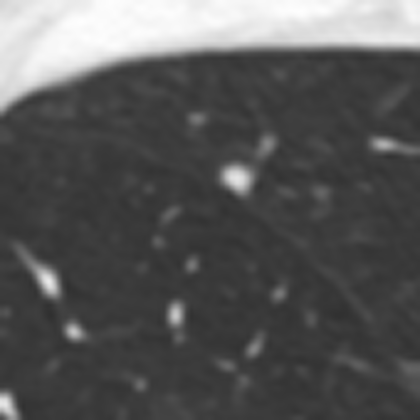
CT of the chest, targeted axial image, lung window (level -550, width 1400 HU).
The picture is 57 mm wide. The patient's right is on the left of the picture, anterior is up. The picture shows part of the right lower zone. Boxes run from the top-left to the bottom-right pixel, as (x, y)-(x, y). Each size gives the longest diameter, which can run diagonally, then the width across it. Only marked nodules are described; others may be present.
This slice shows a nodule of about 4 mm in the right lower lung. Position: (227, 168)-(251, 192).